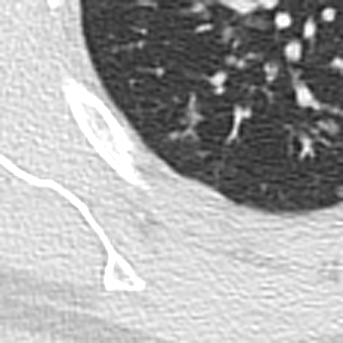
Chest CT, transverse slice, magnified, lung window settings.
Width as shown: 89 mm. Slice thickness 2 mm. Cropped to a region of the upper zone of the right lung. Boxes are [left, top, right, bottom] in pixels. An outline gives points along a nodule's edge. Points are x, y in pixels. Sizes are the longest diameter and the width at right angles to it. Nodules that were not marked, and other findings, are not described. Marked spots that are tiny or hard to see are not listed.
On this image: This slice shows at least two nodules. (1) Lung nodule, 6 mm, in the right upper lung, within [186, 107, 203, 129]. (2) 8 x 4 mm part-solid lung nodule in the right lung, outline 264,55 263,68 270,84 279,79 280,67.
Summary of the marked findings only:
Multiple pulmonary nodules, up to 8 mm here.